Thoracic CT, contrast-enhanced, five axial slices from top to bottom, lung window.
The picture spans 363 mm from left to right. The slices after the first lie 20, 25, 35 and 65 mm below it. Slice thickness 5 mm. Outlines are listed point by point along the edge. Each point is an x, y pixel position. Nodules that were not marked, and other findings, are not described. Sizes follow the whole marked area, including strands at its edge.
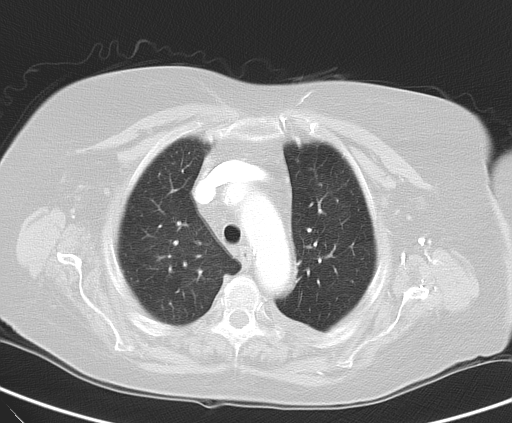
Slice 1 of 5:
No nodule is recorded at this level.
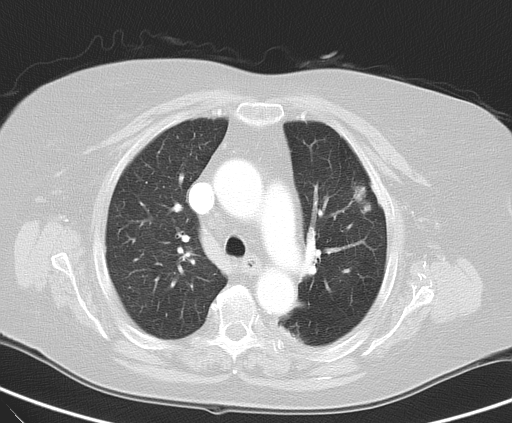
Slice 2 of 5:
This slice shows a solid pulmonary nodule of about 20 by 12 mm in the left lung. Its edge follows 356,187 353,192 353,198 356,201 363,204 365,212 370,211 370,204 365,202 366,200 365,187 364,186.
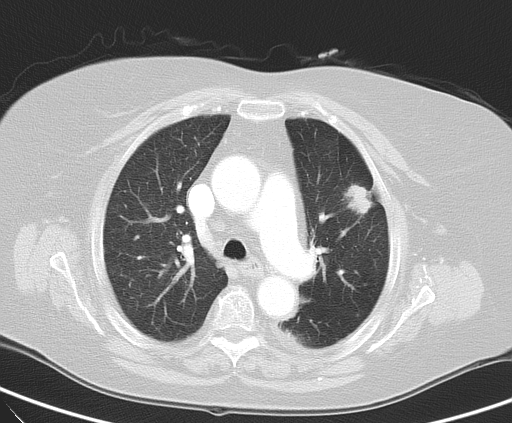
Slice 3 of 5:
It measures about 22 by 20 mm on this slice. It is of uniform soft-tissue density and hides the vessels within it. Its outline runs through 351,186 347,190 347,194 349,196 348,207 356,212 363,214 370,209 372,204 372,201 368,196 369,190 366,187 362,186.
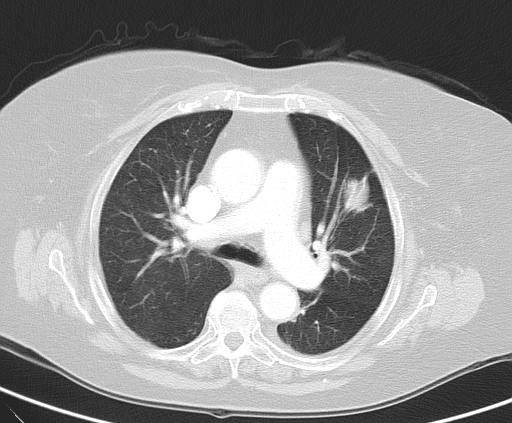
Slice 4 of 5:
At this level it is about 20 by 17 mm. Its outline runs through 364,180 356,180 349,183 347,186 346,196 356,206 364,204 368,198 368,187.
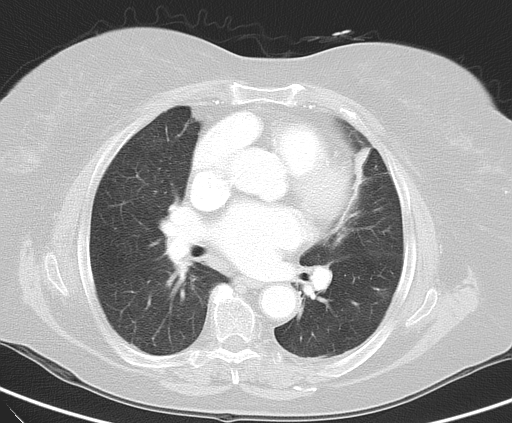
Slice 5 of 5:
No nodule is recorded at this level.
IMPRESSION: Solid pulmonary nodule in the left lung, up to 22 mm on these images.